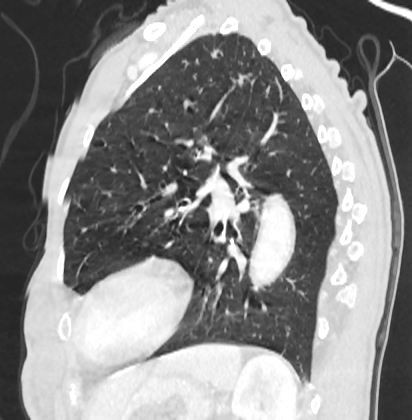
Chest CT, sagittal reformatted image, lung window settings.
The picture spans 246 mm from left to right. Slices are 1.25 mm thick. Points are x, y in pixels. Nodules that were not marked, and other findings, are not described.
- Findings: This plane shows at least three nodules. (1) Nodule, 0.7 x 0.4 cm, in the upper lobe, at (215, 53). (2) 0.8 x 0.4 cm solid nodule in the upper lobe, posterior, at (242, 78). (3) Cluster of touching nodules or irregular nodule, 0.5 x 0.4 cm, in the upper lobe, posteriorly, at (250, 81).